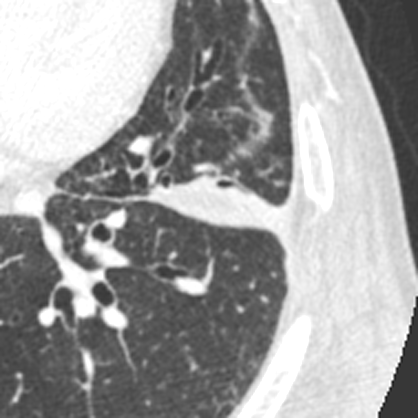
Chest CT, magnified axial image, lung window.
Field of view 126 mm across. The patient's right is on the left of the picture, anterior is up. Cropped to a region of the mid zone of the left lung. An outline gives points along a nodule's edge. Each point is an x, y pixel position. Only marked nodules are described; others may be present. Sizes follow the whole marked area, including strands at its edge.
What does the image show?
This slice shows a solid mass of about 46 by 22 mm in the mid zone of the left lung.
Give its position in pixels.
Its outline runs through 149,197 213,222 266,227 286,244 291,237 300,185 296,181 292,184 292,195 281,208 235,188 219,190 215,180 206,177 188,186 158,186.